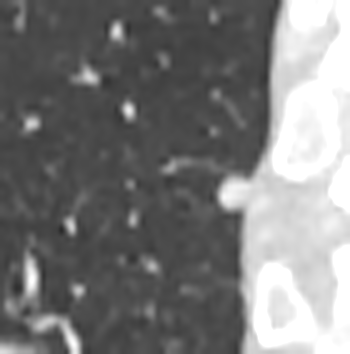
Thoracic CT, targeted coronal reformatted image, lung window settings.
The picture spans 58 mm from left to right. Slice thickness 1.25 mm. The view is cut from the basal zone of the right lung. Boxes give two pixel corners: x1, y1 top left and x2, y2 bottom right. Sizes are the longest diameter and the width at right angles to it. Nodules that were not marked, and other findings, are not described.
{"findings": "Solid pulmonary nodule in the right basal lung, about 8 by 6 mm.", "position": "It lies within x1=220 y1=173 x2=253 y2=210.", "impression": "Solid pulmonary nodule in the right basal lung, 7 mm in average diameter."}